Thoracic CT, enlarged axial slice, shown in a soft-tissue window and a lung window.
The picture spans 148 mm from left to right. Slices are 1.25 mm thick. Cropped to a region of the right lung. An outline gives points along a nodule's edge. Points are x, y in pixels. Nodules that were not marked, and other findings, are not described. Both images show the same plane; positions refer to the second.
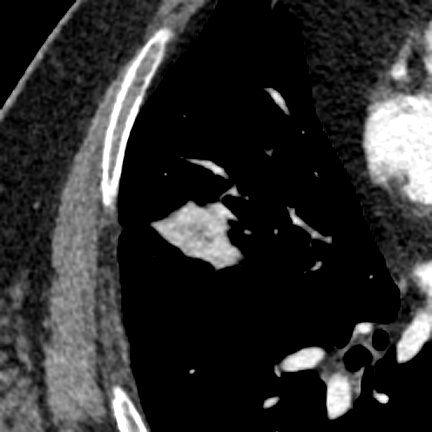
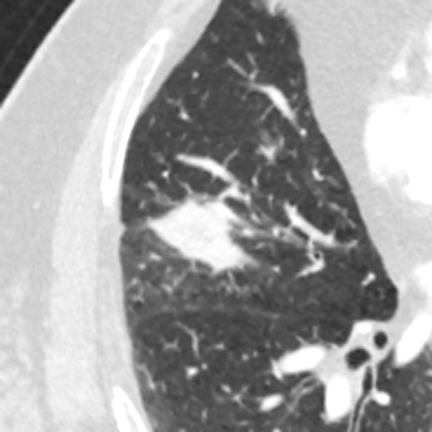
On this image: There is a solid lung mass in the right lung, subpleural, measuring about 36 by 21 mm. It is of soft-tissue attenuation, about 110 HU. Outline: (148, 226) (165, 236) (177, 250) (209, 264) (214, 271) (240, 264) (247, 257) (232, 241) (226, 221) (189, 200) (172, 216).
Conclusion: Solid lung mass in the right lung, 36 mm.